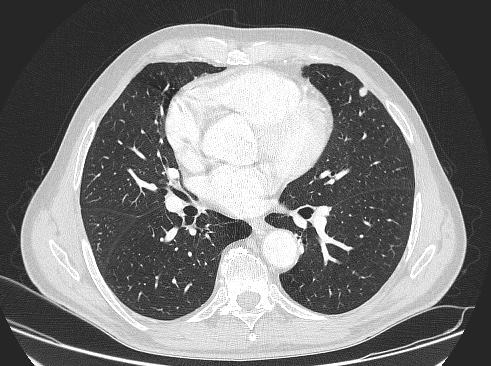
CT of the chest with intravenous contrast, axial image, lung window (level -500, width 1500 HU).
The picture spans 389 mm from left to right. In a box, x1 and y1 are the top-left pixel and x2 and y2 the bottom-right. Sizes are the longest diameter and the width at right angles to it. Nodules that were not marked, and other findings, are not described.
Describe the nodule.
A solid nodule is seen in the left mid lung, anterior, in contact with the chest wall pleura; it measures about 8 mm on this slice.
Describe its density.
It is dense throughout, with no ground-glass part.
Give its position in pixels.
Its bounding box is x1=359 y1=87 x2=367 y2=97.